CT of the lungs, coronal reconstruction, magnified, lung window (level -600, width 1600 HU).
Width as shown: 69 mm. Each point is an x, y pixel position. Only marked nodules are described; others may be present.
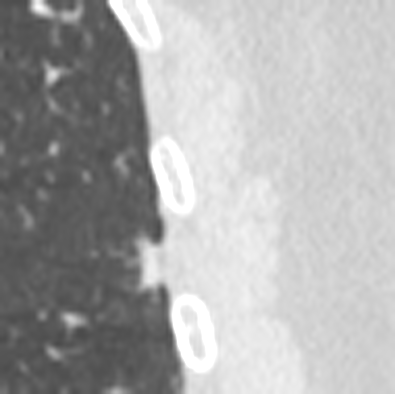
Findings: This plane shows a solid nodule of about 0.7 x 0.6 cm in the lung. It is of uniform soft-tissue density and hides the vessels within it. It lies at (153, 258).